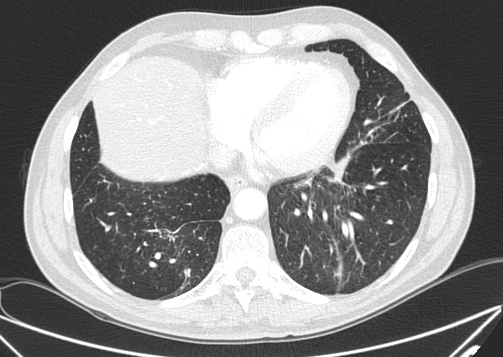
CT of the chest with intravenous contrast, transverse slice, lung window (level -550, width 1400 HU).
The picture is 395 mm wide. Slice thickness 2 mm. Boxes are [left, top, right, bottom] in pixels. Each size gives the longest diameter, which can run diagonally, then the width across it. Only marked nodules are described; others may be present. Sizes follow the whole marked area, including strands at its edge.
A solid mass is seen in the left lower lung; it measures about 24 x 12 mm on this slice. It is larger on the slices above. Location on the image: [333, 157, 349, 185].